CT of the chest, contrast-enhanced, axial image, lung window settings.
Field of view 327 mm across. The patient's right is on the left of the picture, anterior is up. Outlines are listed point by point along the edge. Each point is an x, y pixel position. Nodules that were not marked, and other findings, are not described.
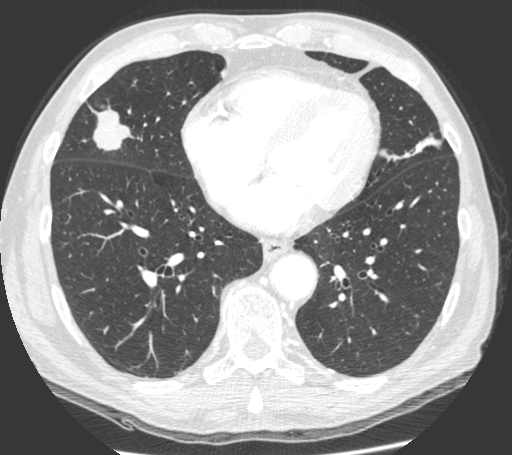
FINDINGS: This slice shows a solid mass of about 2.6 x 2.2 cm in the right lower lung, anterior, subpleural. Its outline runs through (110, 110) (97, 113) (99, 123) (94, 135) (98, 146) (105, 149) (118, 147) (120, 140) (123, 137) (129, 135) (128, 129) (118, 123) (117, 114).